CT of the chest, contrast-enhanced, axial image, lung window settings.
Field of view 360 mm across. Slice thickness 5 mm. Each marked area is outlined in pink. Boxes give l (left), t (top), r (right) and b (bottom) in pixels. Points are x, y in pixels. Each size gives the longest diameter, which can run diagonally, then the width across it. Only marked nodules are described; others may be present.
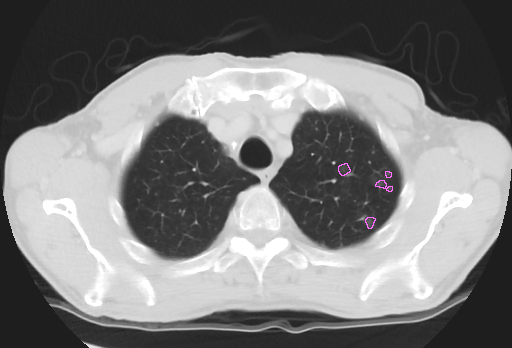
- Findings: Five nodules are seen on this slice. (1) 0.7 x 0.7 cm nodule in the upper zone of the left lung, surrounded by aerated lung, within l=339, t=164, r=349, b=174. (2) Nodule, 0.7 x 0.5 cm, in the left upper zone, posteriorly, peripheral, within l=366, t=218, r=374, b=227. (3) 0.6 x 0.5 cm nodule in the left upper lung, within l=376, t=181, r=385, b=187. (4) Nodule, 0.4 x 0.3 cm, in the left upper lung, at (388, 174). (5) Nodule, 0.3 x 0.3 cm, in the upper zone of the left lung, close to the pleura, at (390, 188).
- Impression: Five pulmonary nodules in the left lung, the largest 0.7 cm on this slice.